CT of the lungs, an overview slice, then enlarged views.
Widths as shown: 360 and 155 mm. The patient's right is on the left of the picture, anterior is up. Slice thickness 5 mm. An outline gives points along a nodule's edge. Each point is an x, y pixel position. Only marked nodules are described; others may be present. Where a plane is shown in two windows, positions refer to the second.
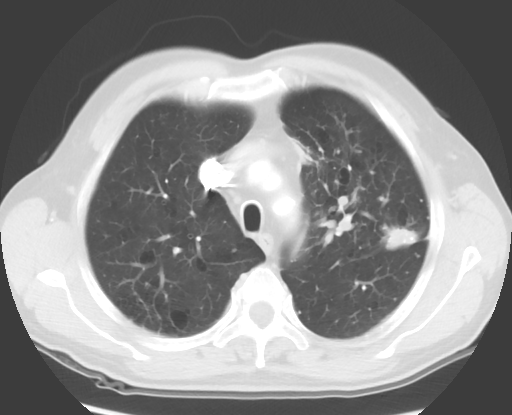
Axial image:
A solid pulmonary nodule is seen in the left upper zone, close to the pleura; it measures about 27 x 22 mm on this slice. Outline: (383, 225) (386, 231) (385, 245) (386, 250) (396, 250) (401, 247) (417, 242) (418, 233) (416, 231) (411, 229) (393, 229).
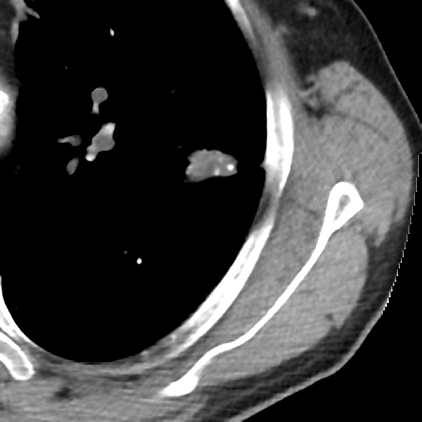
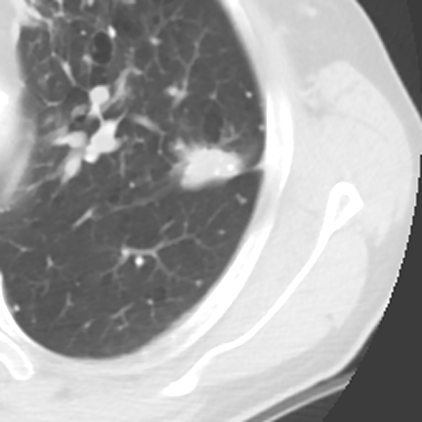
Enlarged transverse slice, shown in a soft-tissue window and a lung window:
A solid pulmonary nodule is seen in the left upper lung, peripheral; it measures about 27 x 22 mm on this slice. It lies about 6 mm from the chest wall pleura. Outline: (176, 142) (181, 153) (179, 185) (182, 190) (201, 190) (211, 184) (240, 175) (242, 172) (243, 157) (230, 149) (195, 149) (179, 141).
Conclusion: Solid pulmonary nodule in the left upper zone, up to 27 mm on these images.